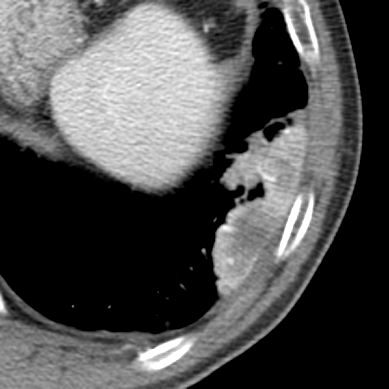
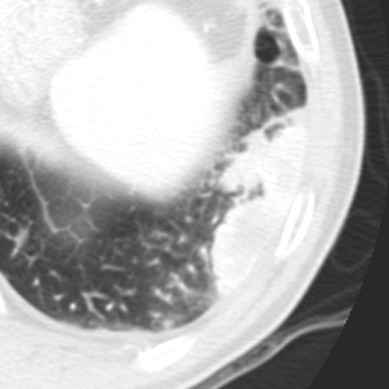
CT of the chest, axial slice, magnified, shown in a soft-tissue window and a lung window.
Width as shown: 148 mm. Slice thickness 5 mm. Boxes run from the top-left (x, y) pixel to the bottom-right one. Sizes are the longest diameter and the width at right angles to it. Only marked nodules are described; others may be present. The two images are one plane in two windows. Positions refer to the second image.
- Findings: Two lesions are seen on this slice. (1) 4 mm nodule, in contact with the chest wall pleura, within (165, 320) to (174, 327). (2) Solid lesion, 77 by 30 mm, within (210, 108) to (308, 291).